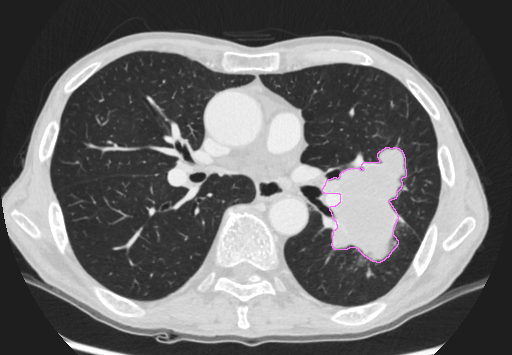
CT of the chest, axial image, lung window.
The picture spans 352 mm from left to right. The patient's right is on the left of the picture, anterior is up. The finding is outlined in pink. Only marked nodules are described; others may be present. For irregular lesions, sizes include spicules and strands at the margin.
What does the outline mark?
Solid mass in the left mid zone, about 81 by 64 mm.